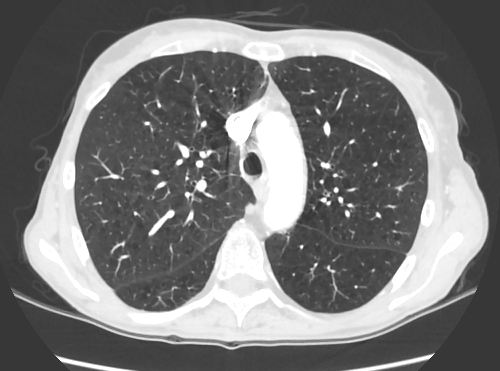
CT of the lungs, five axial slices from top to bottom, lung window.
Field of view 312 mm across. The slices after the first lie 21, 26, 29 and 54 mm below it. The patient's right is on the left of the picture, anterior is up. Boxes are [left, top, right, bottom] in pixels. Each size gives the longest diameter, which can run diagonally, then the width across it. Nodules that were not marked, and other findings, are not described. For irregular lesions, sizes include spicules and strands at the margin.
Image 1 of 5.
No nodule is recorded at this level.
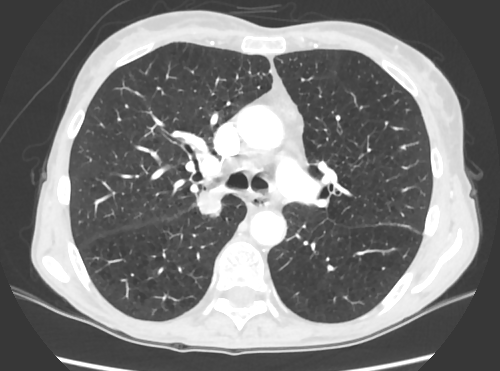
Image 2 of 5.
A solid nodule is seen in the right lung; it measures about 2.0 x 1.7 cm on this slice. Location on the image: [198, 190, 225, 214].
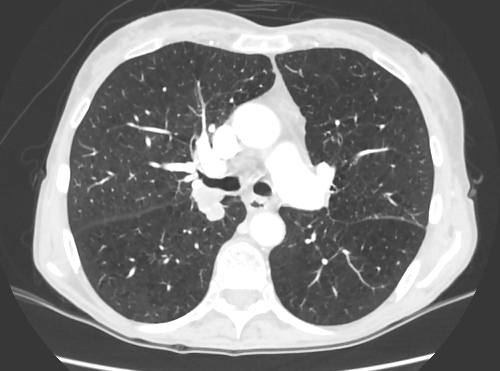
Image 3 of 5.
This slice shows a solid nodule of about 2.6 x 1.9 cm in the right lung. It lies within [193, 183, 224, 220].
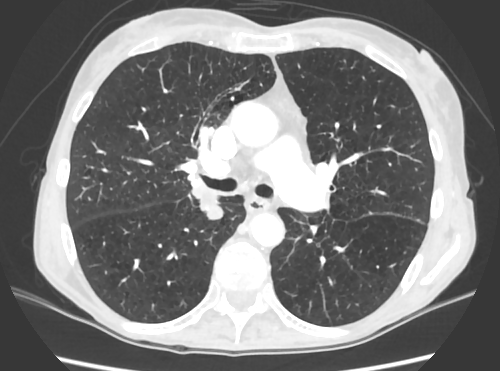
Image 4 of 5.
This slice shows a solid nodule of about 2.6 x 1.5 cm in the right lung. Location on the image: [193, 182, 223, 220].
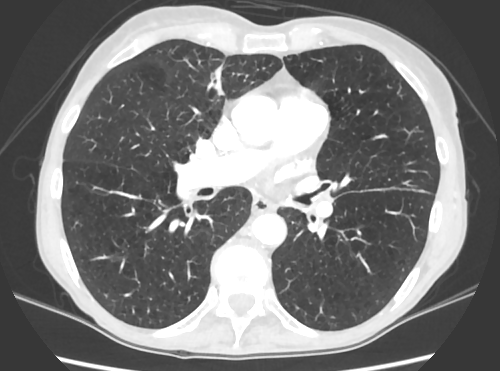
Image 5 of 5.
No nodule is marked on this slice.
Conclusion: Solid nodule in the right lung, up to 2.6 cm on these images.